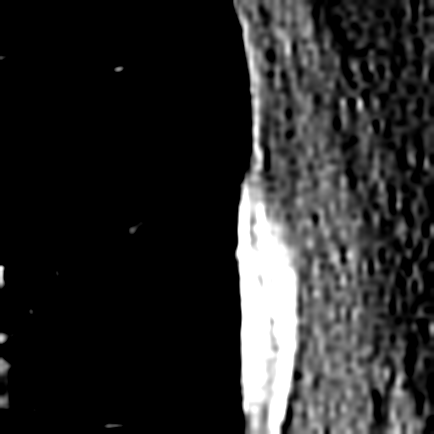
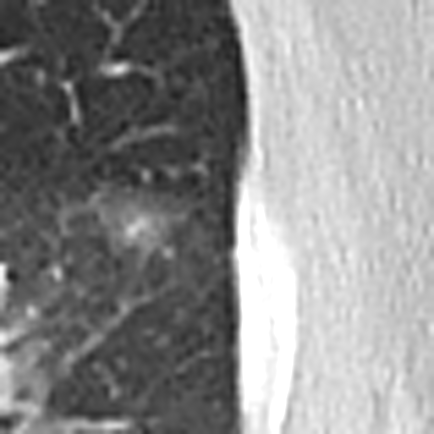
CT of the lungs, axial slice, magnified, shown in a soft-tissue window and a lung window.
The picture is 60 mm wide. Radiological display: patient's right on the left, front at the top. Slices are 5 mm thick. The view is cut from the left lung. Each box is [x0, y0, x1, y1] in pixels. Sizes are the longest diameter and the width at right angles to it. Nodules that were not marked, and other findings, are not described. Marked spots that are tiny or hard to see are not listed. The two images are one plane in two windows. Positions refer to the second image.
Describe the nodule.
Pulmonary nodule in the left lung, subpleural, about 11 by 9 mm.
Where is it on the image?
Location on the image: [110, 198, 175, 262].